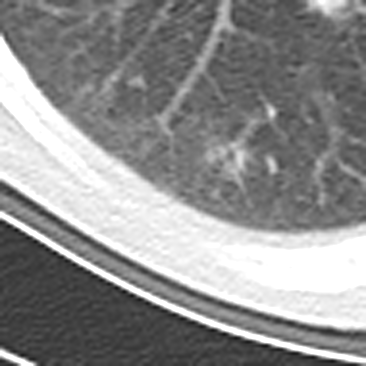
CT of the lungs, axial slice, magnified, lung window settings.
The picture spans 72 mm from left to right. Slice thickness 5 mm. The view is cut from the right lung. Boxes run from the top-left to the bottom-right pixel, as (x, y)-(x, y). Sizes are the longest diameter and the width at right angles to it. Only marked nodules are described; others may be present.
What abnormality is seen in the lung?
Pulmonary nodule in the right lung, about 10 by 9 mm.
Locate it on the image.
It lies within (204, 139)-(253, 180).